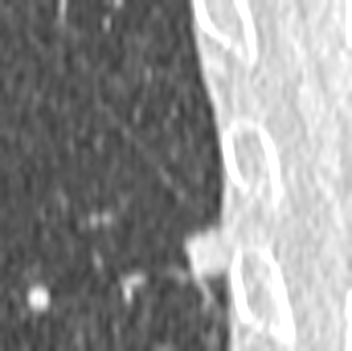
Thoracic CT, coronal reformatted image, magnified, lung window.
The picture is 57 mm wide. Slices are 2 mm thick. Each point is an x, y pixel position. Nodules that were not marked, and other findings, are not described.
- Findings: A solid nodule is seen in the lung; it measures about 0.9 x 0.6 cm on this plane.
- Appearance: It is dense throughout, with no ground-glass part.
- Position: (209, 258).
- Impression: Solid nodule in the lung, mean diameter 0.7 cm.